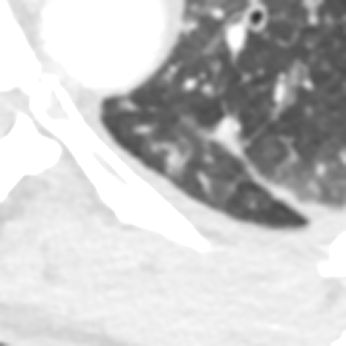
Thoracic CT, enlarged transverse slice, lung window (level -550, width 1400 HU).
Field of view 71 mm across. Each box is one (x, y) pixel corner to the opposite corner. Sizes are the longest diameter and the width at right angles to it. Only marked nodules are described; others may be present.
On this image: There is a solid nodule in the lung, measuring about 5 mm. Position: (168, 153) to (186, 173).